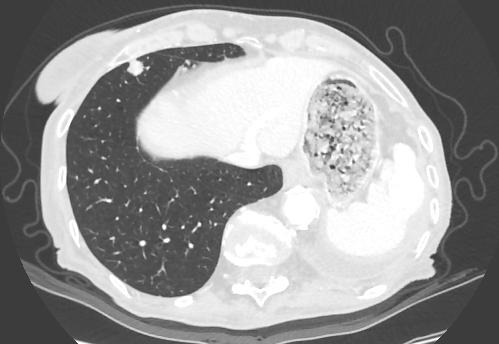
Chest CT with intravenous contrast, an overview slice, then enlarged views.
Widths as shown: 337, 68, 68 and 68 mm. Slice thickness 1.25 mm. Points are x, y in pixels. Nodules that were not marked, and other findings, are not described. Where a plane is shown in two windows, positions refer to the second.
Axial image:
A solid nodule is seen in the right lung, anteriorly, in contact with the chest wall pleura; it measures about 11 x 11 mm on this slice. Position: (136, 68).
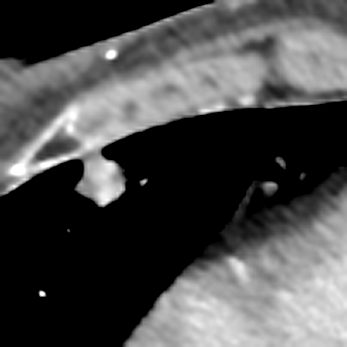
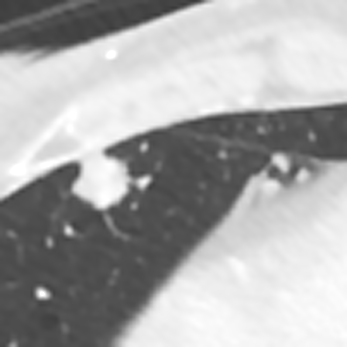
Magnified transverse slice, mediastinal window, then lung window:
This slice shows a solid nodule of about 11 x 11 mm in the lung, in contact with the chest wall pleura. On the soft-tissue window it remains visible, about 110 HU.
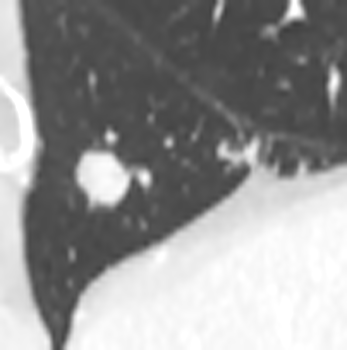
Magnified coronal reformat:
This plane shows a solid nodule of about 12 x 9 mm in the lung.
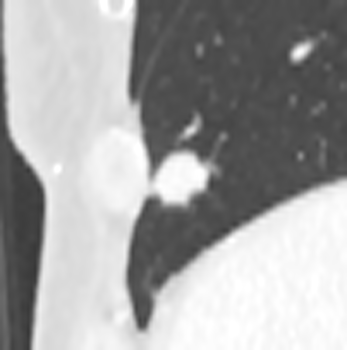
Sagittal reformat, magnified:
A solid nodule is seen in the lung; it measures about 12 x 9 mm on this plane.
Conclusion: Solid nodule in the right lung. It has a volume of about 550 mm³ and a craniocaudal extent of 10 mm.